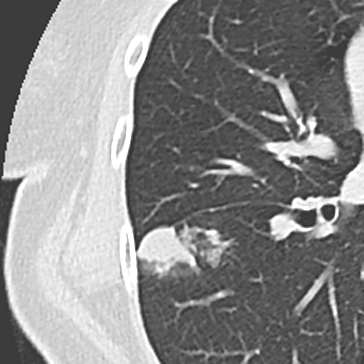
Thoracic CT, targeted axial slice, lung window.
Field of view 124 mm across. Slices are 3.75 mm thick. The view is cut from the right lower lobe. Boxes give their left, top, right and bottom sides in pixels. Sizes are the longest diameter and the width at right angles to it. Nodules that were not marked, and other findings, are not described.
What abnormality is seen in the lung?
A solid lung mass is seen in the right lower lobe; it measures about 19 x 13 mm on this slice.
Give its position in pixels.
It lies within left=138, top=229, right=192, bottom=265.